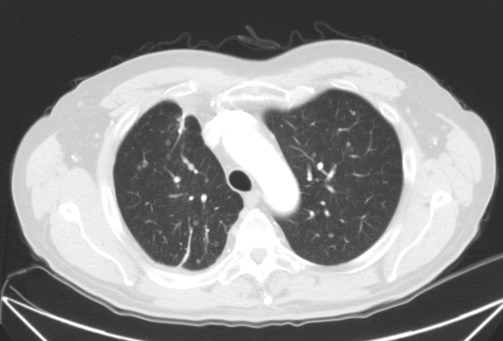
CT of the chest, series of six axial images, cranial to caudal, lung window (level -550, width 1400 HU).
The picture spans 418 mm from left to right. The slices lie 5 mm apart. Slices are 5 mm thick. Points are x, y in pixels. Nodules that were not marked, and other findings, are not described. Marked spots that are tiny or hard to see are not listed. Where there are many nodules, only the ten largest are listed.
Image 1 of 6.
At least nine nodules are seen on this slice. (1) 10 by 6 mm cluster of touching nodules or irregular nodule in the right lung, away from the chest wall, at (145, 166). (2) Nodule, 5 mm, in the right lung, anterior, surrounded by aerated lung, at (168, 142). (3) Nodule, 4 mm, in the right lung, at (168, 158). (4) Nodule, 5 mm, in the right lung, posteriorly, away from the chest wall, at (196, 222). (5) 5 mm nodule in the right lung, posterior, peripheral, at (198, 261). (6) Nodule, 4 mm, in the upper zone of the left lung, away from the chest wall, at (314, 155). (7) 4 mm nodule in the left upper lung, posteriorly, at (330, 235). (8) 4 mm nodule in the left upper lung, at (348, 143). (9) 3 mm nodule in the left upper lung, anteriorly, at (354, 113).
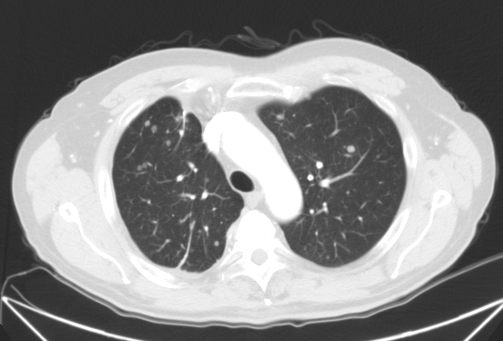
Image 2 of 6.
At least six nodules are seen on this slice. (1) 11 by 6 mm irregular nodule or cluster of touching nodules in the right lung, surrounded by aerated lung, at (145, 164). (2) 12 by 8 mm nodule in the right lung, anteriorly, subpleural, at (154, 129). (3) Nodule, 5 mm, in the right lung, anterior, surrounded by aerated lung, at (167, 142). (4) 4 mm nodule in the right lung, posteriorly, at (216, 243). (5) Nodule, 7 mm, in the left upper zone, anterior, away from the chest wall, at (281, 116). (6) Nodule, 7 mm, in the upper zone of the left lung, surrounded by aerated lung, at (352, 149).
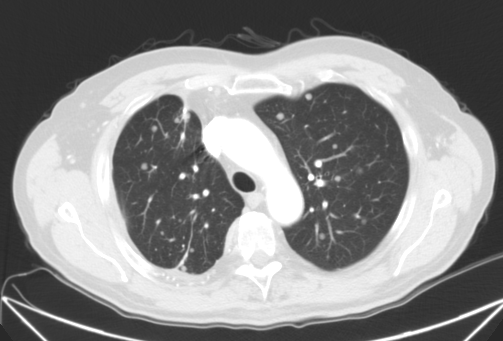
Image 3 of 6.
Numerous pulmonary nodules are seen on this slice. (1) 7 mm nodule in the right lung, surrounded by aerated lung, at (144, 167). (2) 6 mm nodule in the right lung, anteriorly, at (154, 128). (3) Nodule, 6 by 4 mm, in the right lung, posteriorly, against the costal pleura, at (184, 268). (4) 8 mm nodule in the right lung, anteriorly, at (186, 116). (5) 8 mm nodule in the left upper lung, anteriorly, away from the chest wall, at (280, 116). (6) 7 mm nodule in the upper zone of the left lung, anterior, close to the pleura, at (308, 97). (7) Nodule, 6 mm, in the left upper lung, posterior, away from the chest wall, at (323, 236). (8) 6 mm nodule in the left upper lung, away from the chest wall, at (338, 179). (9) 6 mm nodule in the left upper zone, away from the chest wall, at (360, 172). (10) Nodule, 5 mm, in the upper zone of the left lung, posteriorly, away from the chest wall, at (365, 221).
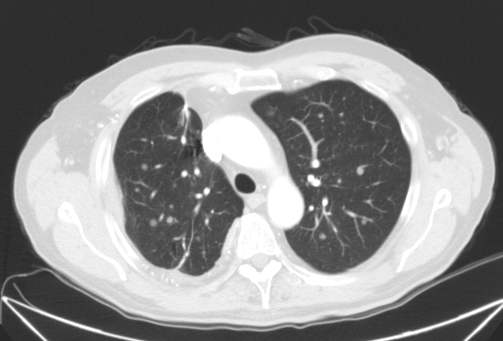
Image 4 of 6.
There are 12 pulmonary nodules on this slice. (1) Nodule, 4 mm, in the right lung, at (137, 191). (2) Nodule, 6 mm, in the right lung, at (144, 166). (3) Nodule, 9 mm, in the right lung, away from the chest wall, at (153, 223). (4) 6 mm nodule in the right lung, surrounded by aerated lung, at (170, 219). (5) 5 mm nodule in the right lung, surrounded by aerated lung, at (170, 206). (6) Nodule, 5 mm, in the right lung, posterior, at (197, 238). (7) Nodule, 5 mm, in the left upper lobe, anteriorly, at (320, 116). (8) 6 mm nodule in the left upper zone, posterior, surrounded by aerated lung, at (322, 236). (9) Nodule, 7 mm, in the left upper lung, surrounded by aerated lung, at (360, 171). (10) 6 mm nodule in the left upper zone, posteriorly, surrounded by aerated lung, at (364, 221).
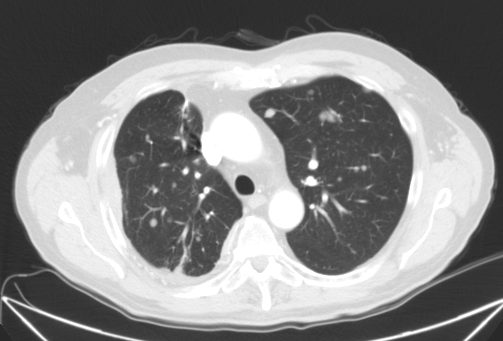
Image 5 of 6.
This slice shows at least nine nodules. (1) Nodule, 8 by 6 mm, in the right lung, at (133, 159). (2) 8 by 6 mm nodule in the right lung, at (153, 222). (3) 5 mm nodule in the right lung, surrounded by aerated lung, at (174, 185). (4) Nodule, 6 mm, in the right lung, posteriorly, at (198, 239). (5) 9 mm nodule, anteriorly, at (270, 113). (6) Nodule, 6 mm, in the left upper lung, anteriorly, peripheral, at (311, 92). (7) Nodule, 15 by 11 mm, in the left upper lobe, anterior, surrounded by aerated lung, at (325, 115). (8) Nodule, 6 mm, in the left upper lung, away from the chest wall, at (340, 179). (9) 11 by 5 mm cluster of touching nodules or irregular nodule in the left upper lung, away from the chest wall, at (363, 168).
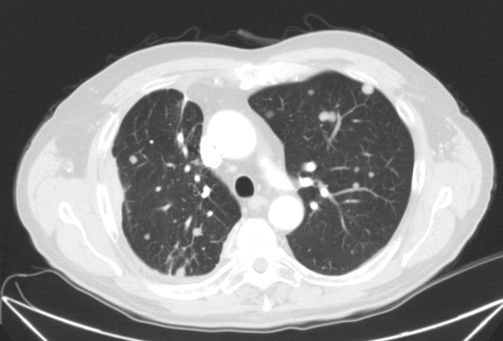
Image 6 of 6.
This slice shows many nodules. (1) Nodule, 8 by 6 mm, in the right lung, at (133, 159). (2) 6 mm nodule in the right lung, posterior, at (146, 236). (3) 6 mm nodule in the right lung, surrounded by aerated lung, at (158, 190). (4) Nodule, 10 by 9 mm, in the right lung, posterior, in contact with the chest wall pleura, at (182, 271). (5) Nodule, 7 by 4 mm, in the right lung, at (196, 161). (6) Nodule, 9 mm, in the right lung, posterior, surrounded by aerated lung, at (197, 233). (7) 8 mm nodule, anterior, at (269, 115). (8) 15 by 10 mm nodule in the left upper lobe, anteriorly, away from the chest wall, at (330, 116). (9) Nodule, 6 mm, in the upper zone of the left lung, at (355, 185). (10) Nodule, 11 by 8 mm, in the upper zone of the left lung, anteriorly, against the costal pleura, at (368, 90).
IMPRESSION: Multiple pulmonary nodules in both lungs.